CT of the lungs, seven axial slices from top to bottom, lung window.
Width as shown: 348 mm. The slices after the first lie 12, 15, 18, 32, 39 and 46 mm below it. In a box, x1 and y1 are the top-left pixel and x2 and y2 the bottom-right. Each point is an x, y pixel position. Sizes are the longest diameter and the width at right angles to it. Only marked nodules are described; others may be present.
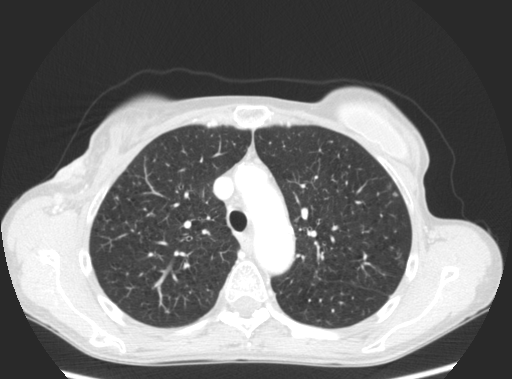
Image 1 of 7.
This slice shows two pulmonary nodules. (1) 0.3 x 0.2 cm nodule in the left upper zone, posteriorly, at (281, 292). (2) Nodule, 0.4 x 0.4 cm, in the left upper lung, at (395, 195).
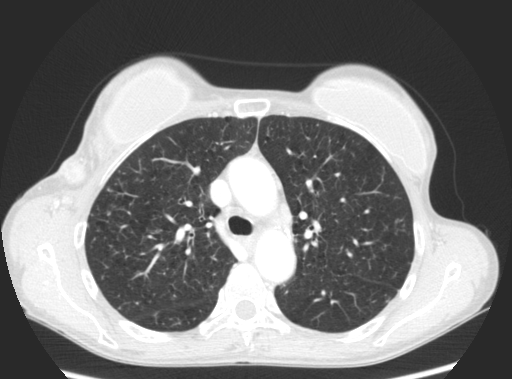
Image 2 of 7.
A nodule is seen in the upper zone of the left lung, anteriorly, subpleural; it measures about 0.3 x 0.3 cm on this slice. It lies at (317, 124).
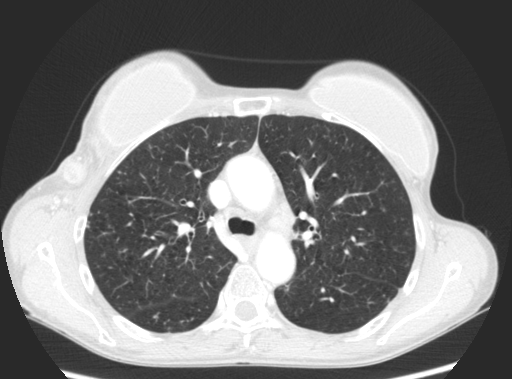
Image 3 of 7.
Two nodules are seen on this slice. (1) 0.6 x 0.2 cm nodule in the right lung, in contact with the chest wall pleura, at (88, 222). (2) Nodule, 0.3 x 0.2 cm, in the right lung, against the costal pleura, at (91, 214).
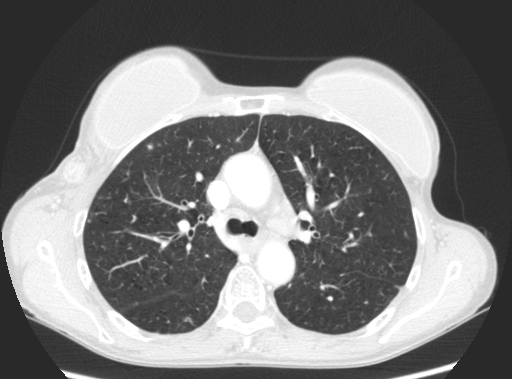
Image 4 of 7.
This slice shows two pulmonary nodules. (1) Nodule, 0.4 x 0.3 cm, in the right lung, abutting the pleura, at (88, 220). (2) 0.4 x 0.4 cm nodule in the right lung, anteriorly, peripheral, at (150, 147).
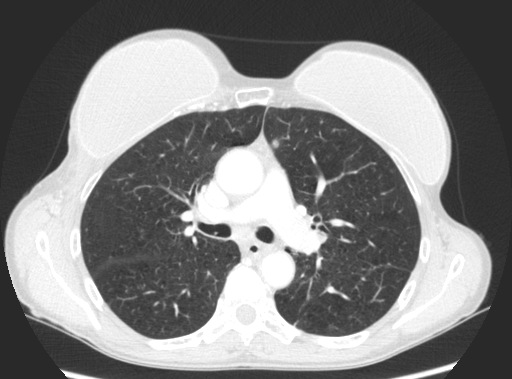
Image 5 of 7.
There is a solid nodule in the left lung, anterior, measuring about 0.6 x 0.5 cm. Location on the image: x1=273 y1=140 x2=279 y2=148.
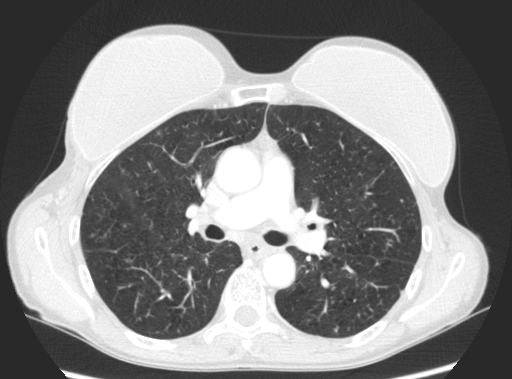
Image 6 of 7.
There are two pulmonary nodules on this slice. (1) 0.6 x 0.4 cm nodule in the left mid zone, posteriorly, subpleural, within x1=333 y1=325 x2=339 y2=333. (2) 0.3 x 0.3 cm nodule in the left mid zone, close to the pleura, at (401, 200).
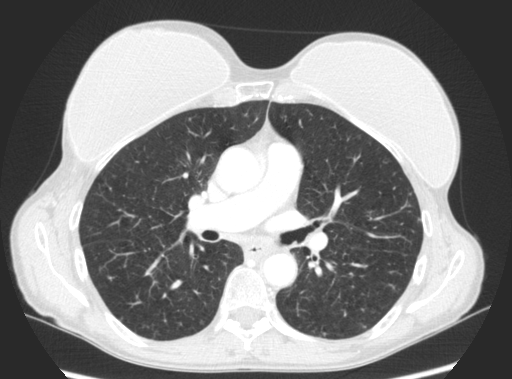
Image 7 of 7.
Two nodules are seen on this slice. (1) Nodule, 0.4 x 0.4 cm, in the right mid lung, posteriorly, in contact with the chest wall pleura, at (121, 318). (2) Nodule, 0.4 x 0.4 cm, in the right mid lung, posterior, close to the pleura, within x1=199 y1=321 x2=205 y2=325.
IMPRESSION: Multiple pulmonary nodules in both lungs.